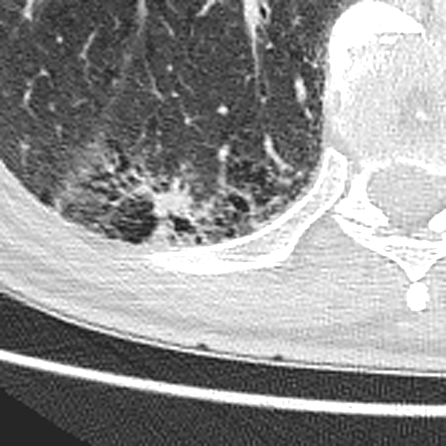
CT of the lungs, targeted axial image, lung window.
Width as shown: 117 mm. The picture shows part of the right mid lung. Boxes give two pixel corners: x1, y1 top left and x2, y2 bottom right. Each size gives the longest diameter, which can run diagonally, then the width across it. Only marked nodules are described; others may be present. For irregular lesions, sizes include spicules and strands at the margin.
Findings: Irregular solid nodule in the right mid lung, in contact with the chest wall pleura, about 21 x 20 mm. It is dense throughout, with no ground-glass part. Location on the image: x1=136 y1=181 x2=213 y2=246.
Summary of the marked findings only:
21 mm solid nodule in the right mid lung.